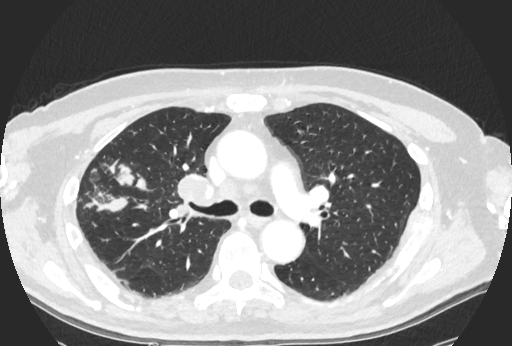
CT of the lungs, six axial slices from top to bottom, lung window.
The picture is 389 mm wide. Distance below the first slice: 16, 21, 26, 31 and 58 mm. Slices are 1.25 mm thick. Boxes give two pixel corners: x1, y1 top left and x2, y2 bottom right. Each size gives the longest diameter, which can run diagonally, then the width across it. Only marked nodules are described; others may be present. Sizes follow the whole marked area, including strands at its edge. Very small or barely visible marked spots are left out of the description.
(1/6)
A solid nodule is seen in the right lung, away from the chest wall; it measures about 26 x 10 mm on this slice. It lies within x1=93 y1=198 x2=126 y2=210.
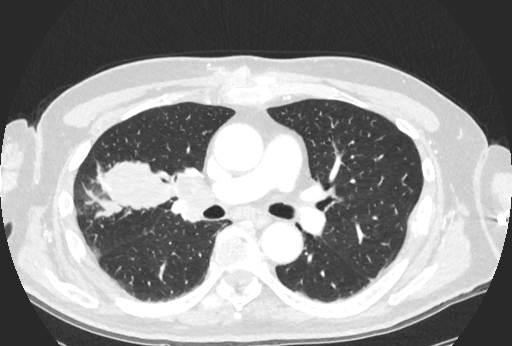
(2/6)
This slice shows a solid mass of about 64 x 41 mm in the mid zone of the right lung. Location on the image: x1=88 y1=162 x2=170 y2=218.
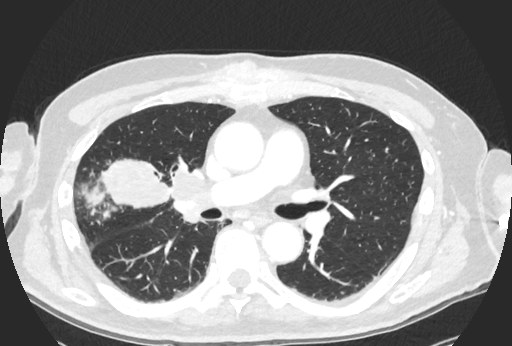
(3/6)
This slice shows a solid mass of about 64 x 38 mm in the right mid zone. It is of uniform soft-tissue density and hides the vessels within it. Its bounding box is x1=86 y1=160 x2=169 y2=208.
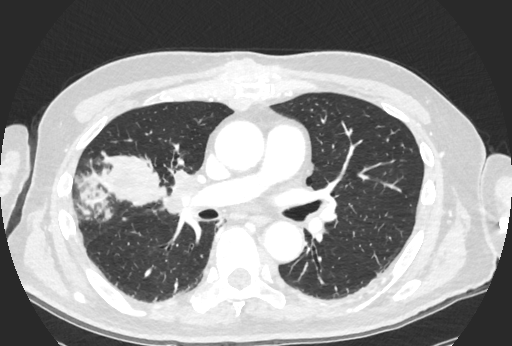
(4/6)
A solid mass is seen in the right mid lung; it measures about 68 x 51 mm on this slice. It lies within x1=77 y1=153 x2=165 y2=220.
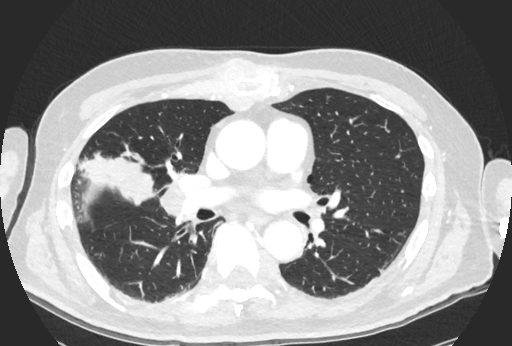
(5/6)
A solid mass is seen in the mid zone of the right lung; it measures about 60 x 29 mm on this slice. Its bounding box is x1=80 y1=154 x2=153 y2=204.
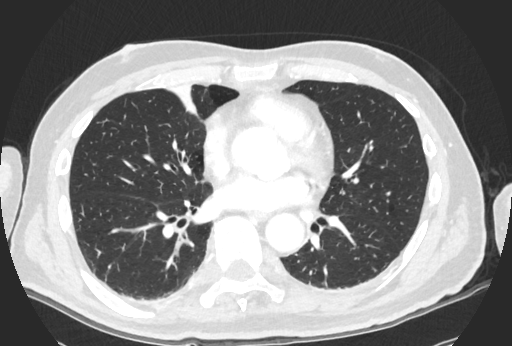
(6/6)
No marked nodule on this slice.
Conclusion: These slices show multiple lesions in the right lung.